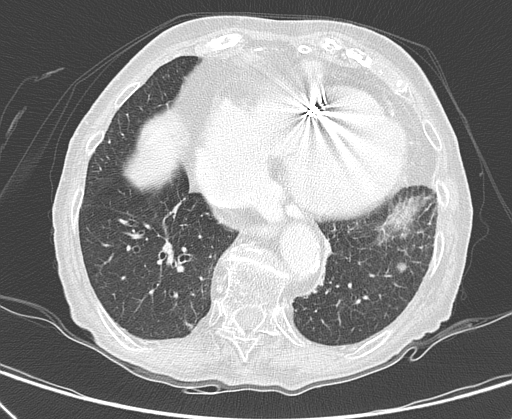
CT of the lungs, transverse slice, lung window settings.
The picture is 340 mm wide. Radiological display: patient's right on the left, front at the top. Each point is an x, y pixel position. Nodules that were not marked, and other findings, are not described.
- Findings: This slice shows a solid lung nodule of about 0.7 x 0.7 cm in the left lower lung.
- Position: (402, 268).